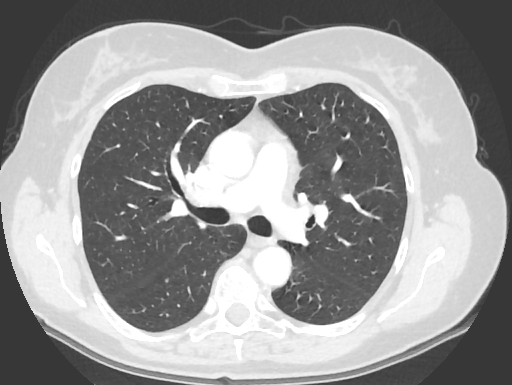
Thoracic CT with intravenous contrast, whole-chest slice followed by magnified views.
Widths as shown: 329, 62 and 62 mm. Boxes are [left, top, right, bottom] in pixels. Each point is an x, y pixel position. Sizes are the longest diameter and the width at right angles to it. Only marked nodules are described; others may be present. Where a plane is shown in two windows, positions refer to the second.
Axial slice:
Pulmonary nodule in the mid zone of the right lung, posteriorly, surrounded by aerated lung, about 4 mm. Position: (167, 280).
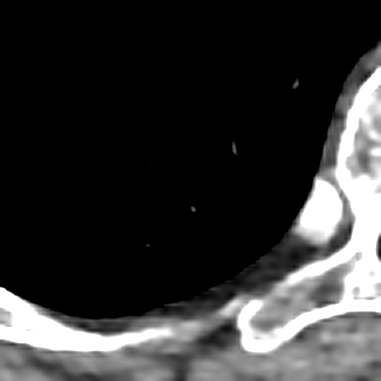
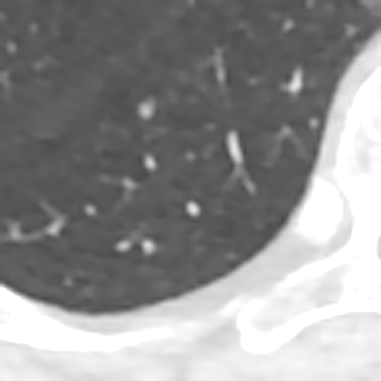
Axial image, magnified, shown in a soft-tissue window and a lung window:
Pulmonary nodule in the right mid zone, surrounded by aerated lung, about 4 mm. It lies within [139, 99, 157, 122].
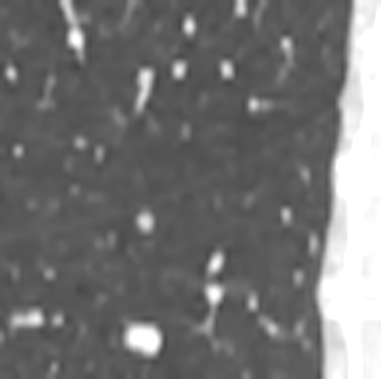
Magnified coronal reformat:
This plane shows a pulmonary nodule of about 4 mm in the right mid zone. It lies within [139, 209, 157, 231].
IMPRESSION: Pulmonary nodule in the right mid zone. It is 4 mm at its widest and spans 4 mm craniocaudally.